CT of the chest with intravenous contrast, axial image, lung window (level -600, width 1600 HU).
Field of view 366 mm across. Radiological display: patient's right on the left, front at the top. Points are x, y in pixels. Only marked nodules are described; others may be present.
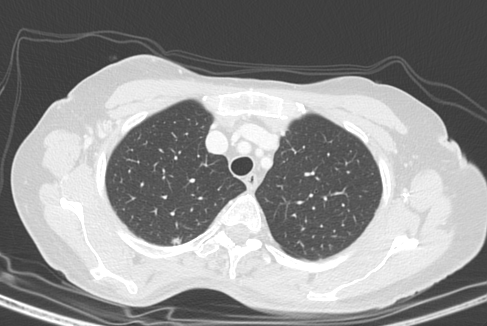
Findings: Nodule in the right upper lung, posteriorly, in contact with the chest wall pleura, about 0.9 x 0.6 cm. It lies at (178, 240).
Conclusion: Nodule in the right upper lung, 0.8 cm in average diameter.